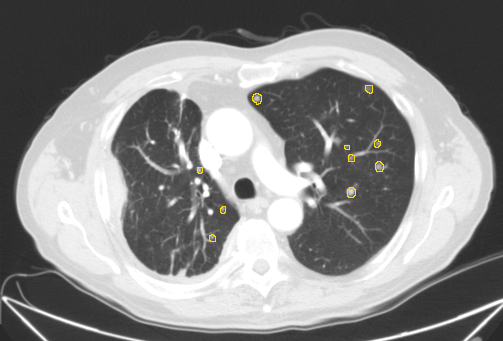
CT of the chest, axial image, lung window (level -550, width 1400 HU).
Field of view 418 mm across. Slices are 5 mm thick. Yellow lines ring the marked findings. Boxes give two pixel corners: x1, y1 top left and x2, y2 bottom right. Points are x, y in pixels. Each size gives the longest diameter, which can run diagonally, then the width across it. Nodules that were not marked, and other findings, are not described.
There are ten pulmonary nodules on this slice. (1) Nodule, 4 mm, in the right lung, at (199, 169). (2) 5 mm nodule in the right lung, posteriorly, at (212, 238). (3) Nodule, 5 mm, in the right lung, at (223, 209). (4) Nodule, 8 x 6 mm, anteriorly, within x1=253 y1=94 x2=260 y2=103. (5) 3 mm nodule in the left upper lung, surrounded by aerated lung, at (347, 147). (6) Nodule, 5 mm, in the left upper lung, away from the chest wall, at (351, 158). (7) 7 mm nodule in the upper zone of the left lung, within x1=348 y1=188 x2=354 y2=196. (8) 6 mm nodule in the left upper lung, anterior, at (369, 88). (9) 5 mm nodule in the upper zone of the left lung, surrounded by aerated lung, at (377, 143). (10) 7 mm nodule in the upper zone of the left lung, surrounded by aerated lung, within x1=376 y1=162 x2=382 y2=170.